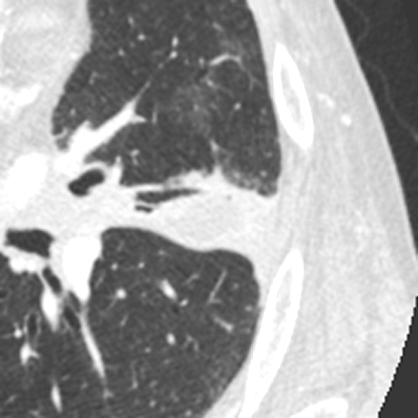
Thoracic CT, enlarged transverse slice, lung window settings.
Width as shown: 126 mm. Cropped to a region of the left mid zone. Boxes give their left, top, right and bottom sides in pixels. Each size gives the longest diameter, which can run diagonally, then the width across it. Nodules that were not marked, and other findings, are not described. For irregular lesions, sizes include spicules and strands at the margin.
Findings: Solid lung mass in the mid zone of the left lung, about 42 x 35 mm. It is of uniform soft-tissue density and hides the vessels within it. Its bounding box is left=137, top=171, right=272, bottom=277.